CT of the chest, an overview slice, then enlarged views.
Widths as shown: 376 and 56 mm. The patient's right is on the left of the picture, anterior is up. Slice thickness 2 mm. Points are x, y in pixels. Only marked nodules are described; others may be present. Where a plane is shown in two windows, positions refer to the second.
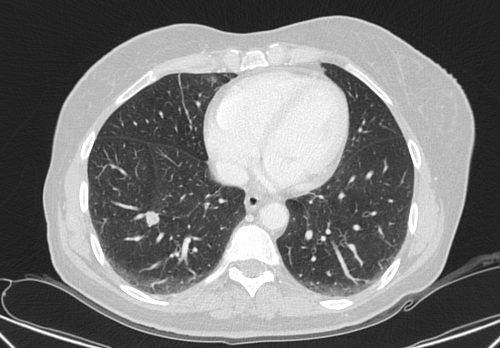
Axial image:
Solid nodule in the right lung, surrounded by aerated lung, about 10 by 9 mm. Location on the image: (153, 219).
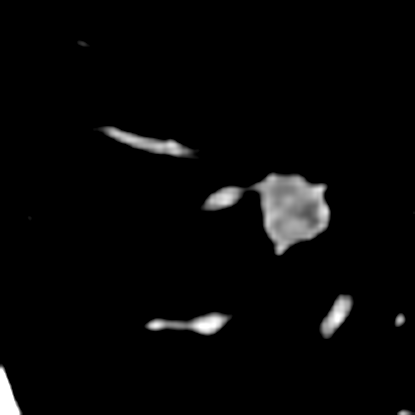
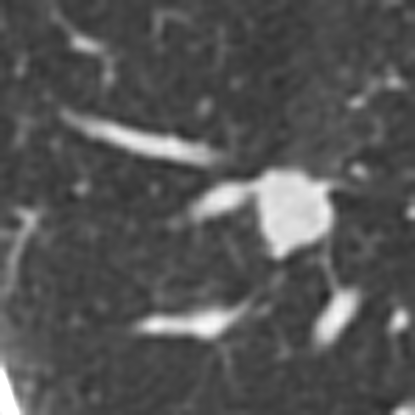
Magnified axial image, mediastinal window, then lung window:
A solid nodule is seen in the right lung, surrounded by aerated lung; it measures about 10 by 9 mm on this slice. It is dense throughout, with no ground-glass part.
IMPRESSION: Solid nodule in the right lung, up to 10 mm on these images.